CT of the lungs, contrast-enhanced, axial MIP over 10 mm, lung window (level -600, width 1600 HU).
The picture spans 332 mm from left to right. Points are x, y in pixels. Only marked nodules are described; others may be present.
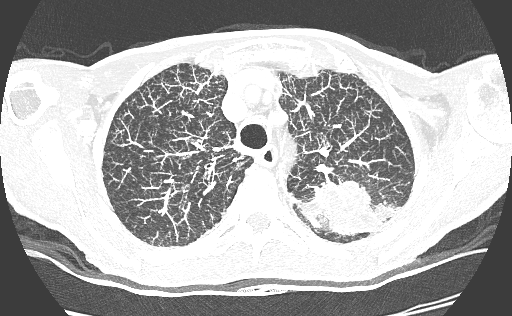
There is a solid mass in the left upper lung, posterior, measuring about 74 x 37 mm. It lies at (346, 208).